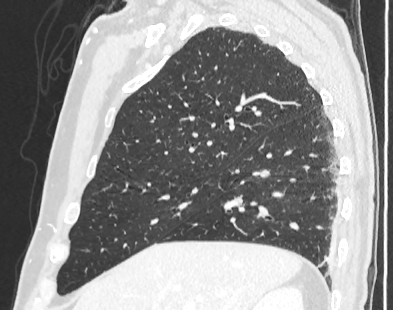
CT of the lungs, contrast-enhanced, sagittal reformat, lung window.
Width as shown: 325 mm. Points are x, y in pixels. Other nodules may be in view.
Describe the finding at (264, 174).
Solid nodule in the lung, posteriorly, about 7 by 5 mm.